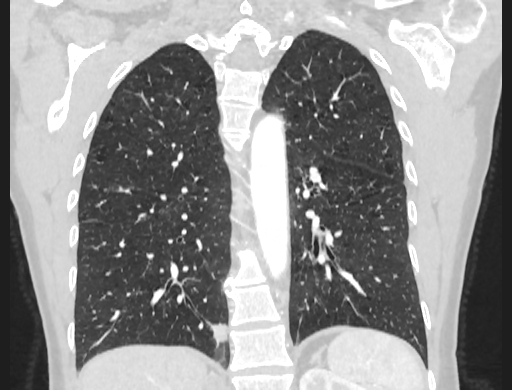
CT of the lungs, coronal reformatted image, lung window (level -450, width 1500 HU).
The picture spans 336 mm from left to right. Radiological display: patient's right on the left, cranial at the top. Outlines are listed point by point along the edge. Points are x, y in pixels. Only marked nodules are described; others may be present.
A solid pulmonary nodule is seen in the right lower lobe; it measures about 1.5 x 1.2 cm on this plane. It is dense throughout, with no ground-glass part. Its outline runs through (211, 323) (214, 338) (218, 341) (224, 341) (227, 338) (228, 326) (225, 323).